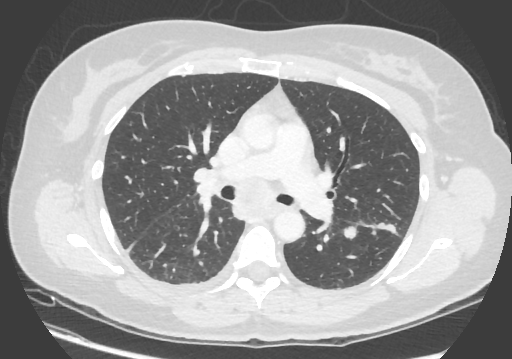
CT of the chest, contrast-enhanced, axial slice, lung window.
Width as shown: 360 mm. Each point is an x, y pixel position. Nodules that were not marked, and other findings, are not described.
- Findings: Two nodules are seen on this slice. (1) 11 x 9 mm solid lesion in the left lung, peripheral, at (350, 233). (2) 15 x 6 mm solid lesion in the left lung, peripheral, at (383, 226).
- Impression: Multiple pulmonary nodules in the left lung, up to 15 mm here.